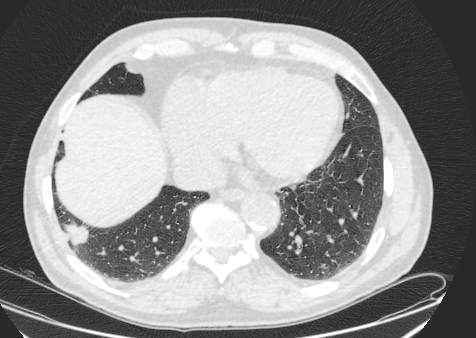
CT of the lungs, non-contrast, transverse slice, lung window settings.
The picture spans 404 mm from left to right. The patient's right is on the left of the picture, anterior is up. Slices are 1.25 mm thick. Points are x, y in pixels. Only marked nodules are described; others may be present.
{"findings": "A solid lung nodule is seen in the right lung, posteriorly; it measures about 28 by 22 mm on this slice.", "appearance": "It is of uniform soft-tissue density and hides the vessels within it.", "position": "(77, 235).", "impression": "Solid lung nodule in the right lung, 28 mm."}